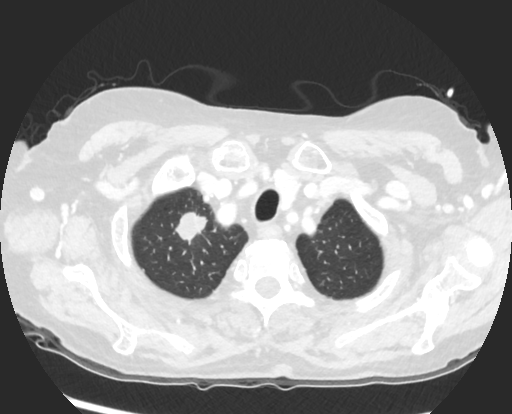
CT of the lungs, contrast-enhanced, whole-chest slice followed by magnified views.
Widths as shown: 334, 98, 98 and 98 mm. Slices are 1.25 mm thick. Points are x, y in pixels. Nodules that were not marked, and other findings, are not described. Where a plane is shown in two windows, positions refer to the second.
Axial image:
A solid nodule is seen in the right lung; it measures about 21 by 18 mm on this slice. It lies at (190, 225).
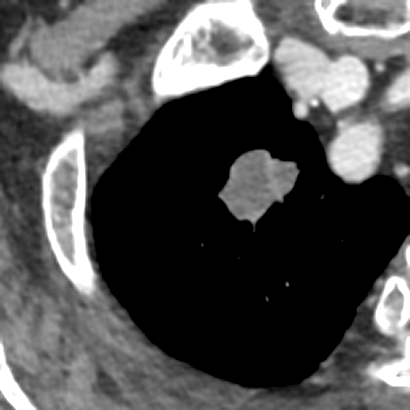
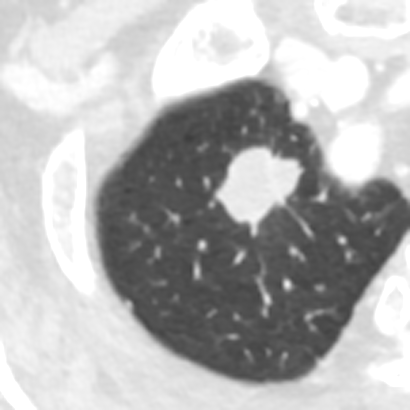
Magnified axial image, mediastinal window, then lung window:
Solid nodule in the lung, about 21 by 18 mm. It is of soft-tissue attenuation, about 30 HU.
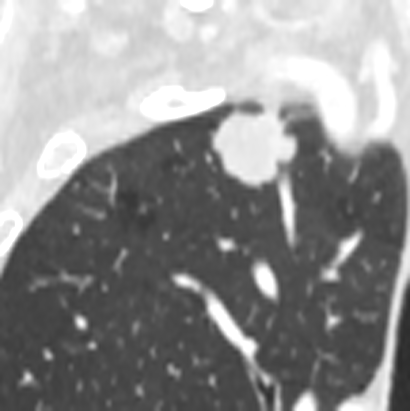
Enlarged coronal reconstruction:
A solid nodule is seen in the lung; it measures about 20 by 19 mm on this plane.
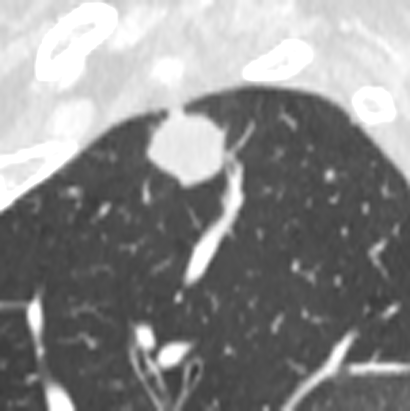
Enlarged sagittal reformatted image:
This plane shows a solid nodule of about 20 by 18 mm in the lung.
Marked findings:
Solid nodule in the right lung. It measures 21 by 18 mm on its widest slice and 19 mm from top to bottom, volume about 2.9 mL.